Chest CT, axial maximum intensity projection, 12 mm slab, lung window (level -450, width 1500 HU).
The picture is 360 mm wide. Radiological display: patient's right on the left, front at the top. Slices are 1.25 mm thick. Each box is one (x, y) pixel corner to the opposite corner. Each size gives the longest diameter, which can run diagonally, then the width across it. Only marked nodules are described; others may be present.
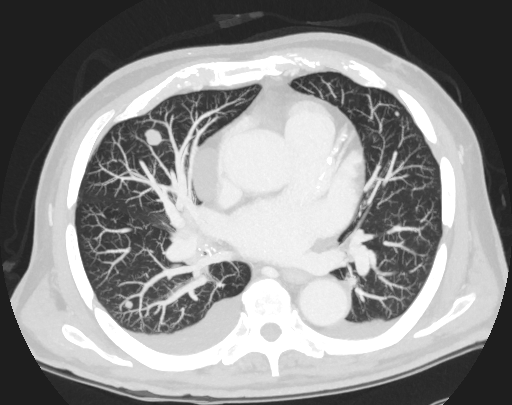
FINDINGS: Two nodules are seen on this projection. (1) 0.5 x 0.5 cm nodule in the right lung, posteriorly, within (126, 301) to (132, 308). (2) 1.2 x 1.0 cm solid nodule in the right lung, anterior, within (147, 130) to (161, 145).
IMPRESSION: Two pulmonary nodules in the right lung, the largest 1.2 cm on this projection.